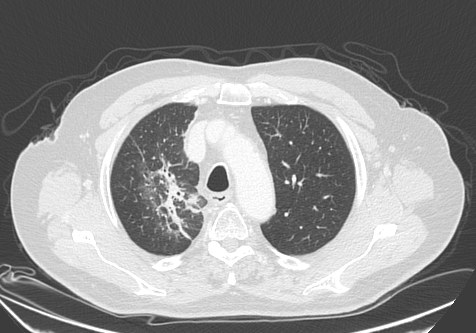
CT of the chest, contrast-enhanced, six axial slices from top to bottom, lung window settings.
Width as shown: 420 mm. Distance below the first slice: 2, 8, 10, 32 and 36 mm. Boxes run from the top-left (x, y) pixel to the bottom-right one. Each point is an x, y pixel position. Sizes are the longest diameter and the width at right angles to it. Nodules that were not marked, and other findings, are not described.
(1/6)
There is a solid nodule in the right upper lobe, measuring about 0.8 x 0.7 cm. It is larger on the slices below. Position: (189, 196) to (196, 203).
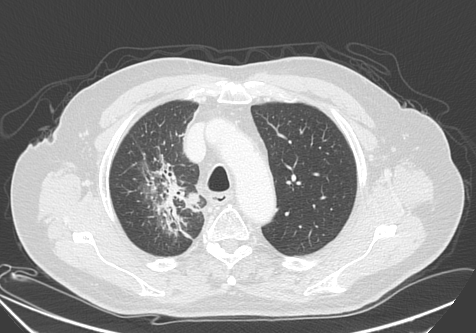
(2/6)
Solid nodule in the right upper lobe, about 1.0 x 1.0 cm. It is larger on the slices below. Its bounding box is (188, 194) to (199, 203).
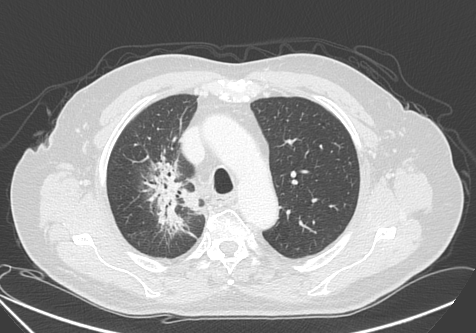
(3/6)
There is a solid nodule in the right upper lobe, measuring about 1.7 x 1.5 cm. Location on the image: (184, 192) to (199, 210).
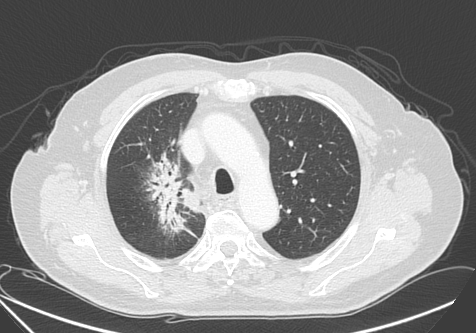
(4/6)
There is a solid nodule in the right upper lobe, abutting the mediastinal or hilar structures, measuring about 2.3 x 1.5 cm. It is dense throughout, with no ground-glass part. Location on the image: (182, 189) to (199, 211).
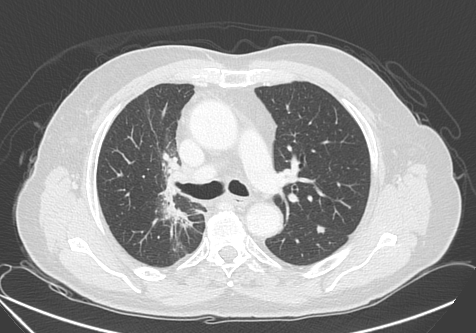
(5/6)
There is a solid nodule in the left lung, posteriorly, measuring about 0.6 x 0.5 cm. Location on the image: (320, 229).
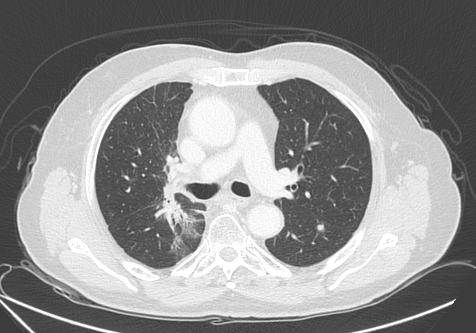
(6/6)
There is a solid nodule in the left lung, posterior, measuring about 0.4 x 0.4 cm. It is larger on the slices above. Position: (320, 227).
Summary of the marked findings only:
These slices show multiple nodules in both lungs.